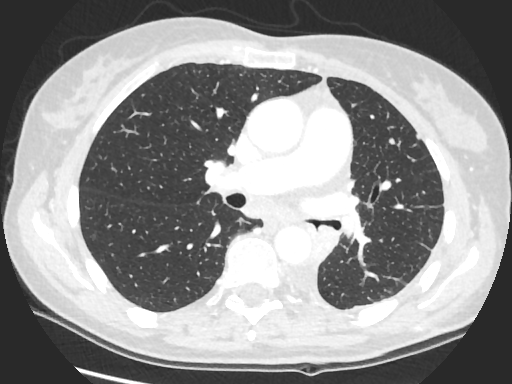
CT of the lungs, contrast-enhanced, six axial slices from top to bottom, lung window (level -550, width 1400 HU).
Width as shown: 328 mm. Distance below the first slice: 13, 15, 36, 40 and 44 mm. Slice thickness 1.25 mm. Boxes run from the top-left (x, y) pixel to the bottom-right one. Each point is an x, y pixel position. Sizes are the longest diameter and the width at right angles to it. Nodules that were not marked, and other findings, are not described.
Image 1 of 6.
There is a lung nodule in the left mid zone, measuring about 5 mm. Position: (392, 141).
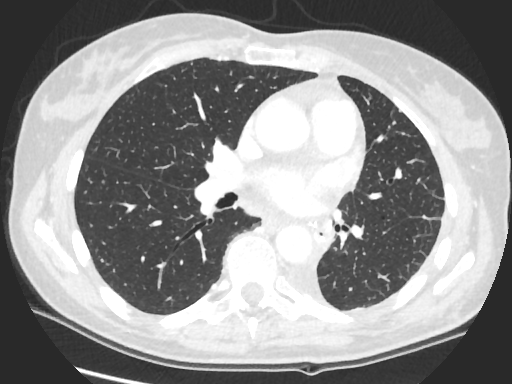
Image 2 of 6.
Lung nodule in the right mid zone, about 3 mm. It lies at (103, 182).
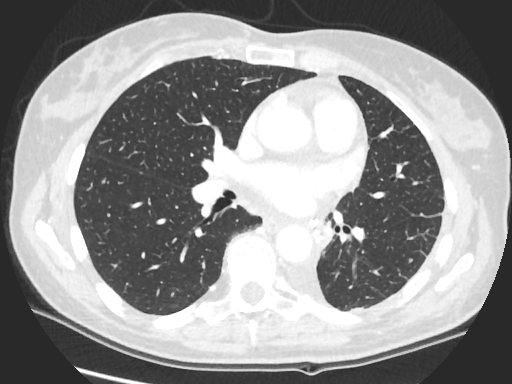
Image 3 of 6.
Two nodules are seen on this slice. (1) Lung nodule, 3 mm, in the mid zone of the right lung, at (103, 182). (2) Lung nodule, 3 mm, in the right mid zone, away from the chest wall, at (108, 214).
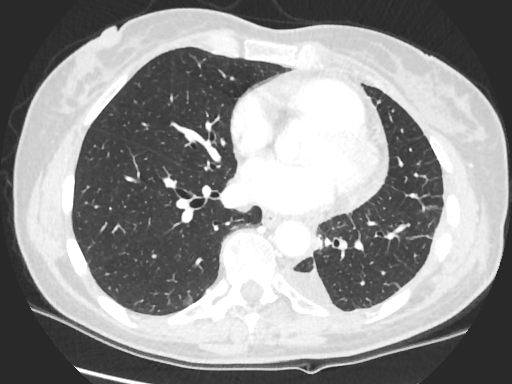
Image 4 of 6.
This slice shows a lung nodule of about 4 mm in the lower zone of the right lung, posteriorly, away from the chest wall. Position: (154, 256).
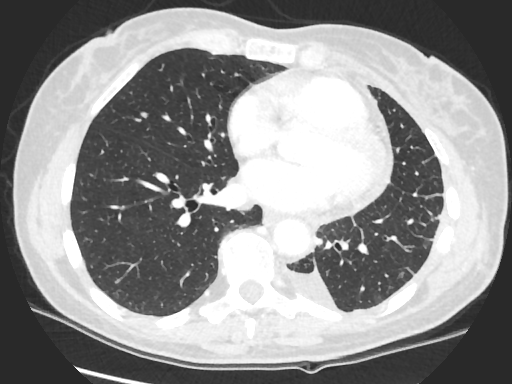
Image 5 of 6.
There is a solid lung nodule in the right lung, anteriorly, measuring about 5 mm. Its bounding box is (141, 113) to (148, 118).
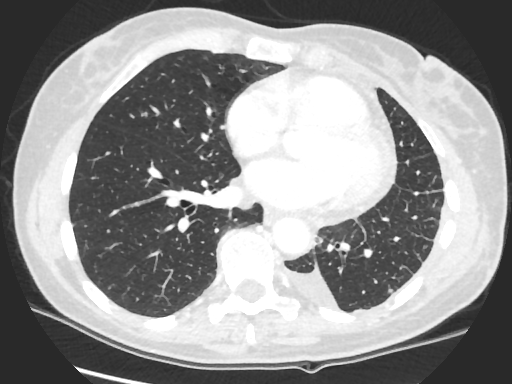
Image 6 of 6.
There are two pulmonary nodules on this slice. (1) 3 mm lung nodule in the lower zone of the right lung, away from the chest wall, at (108, 231). (2) 4 mm solid lung nodule in the right lung, anteriorly, at (145, 114).
Impression: These slices show multiple nodules in both lungs.